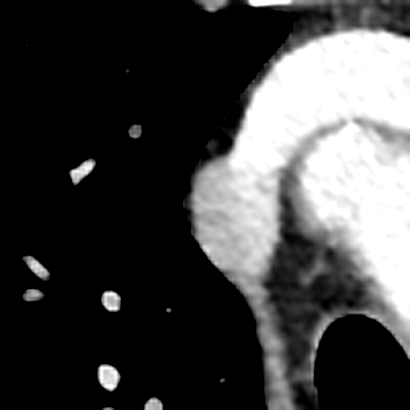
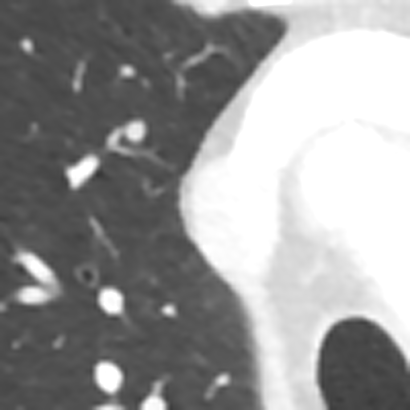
CT of the chest, magnified transverse slice, shown in a soft-tissue window and a lung window.
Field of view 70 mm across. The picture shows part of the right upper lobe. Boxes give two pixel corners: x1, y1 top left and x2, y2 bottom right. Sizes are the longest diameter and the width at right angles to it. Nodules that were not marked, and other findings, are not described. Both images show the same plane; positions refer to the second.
Findings: A nodule is seen in the right upper lobe, surrounded by aerated lung; it measures about 5 mm on this slice. It lies within x1=119 y1=119 x2=147 y2=146.
IMPRESSION: Right upper lobe: nodule, mean diameter 5 mm.